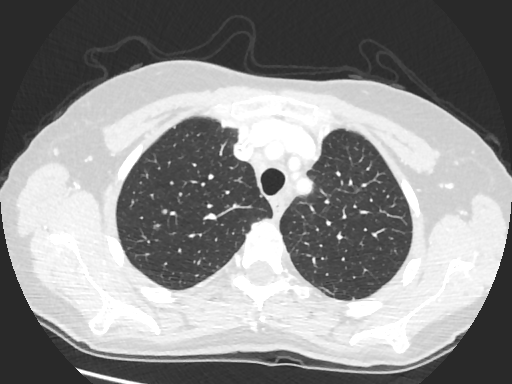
CT of the chest with intravenous contrast, axial slice, lung window.
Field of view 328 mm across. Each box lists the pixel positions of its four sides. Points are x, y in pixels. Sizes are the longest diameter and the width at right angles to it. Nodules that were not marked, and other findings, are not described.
FINDINGS: Two nodules are seen on this slice. (1) Nodule, 4 mm, in the right upper lobe, at (157, 226). (2) Nodule, 4 mm, in the right upper zone, surrounded by aerated lung, within left=162, top=209, right=168, bottom=214.
Summary: Two pulmonary nodules in the right lung, the largest 4 mm on this slice.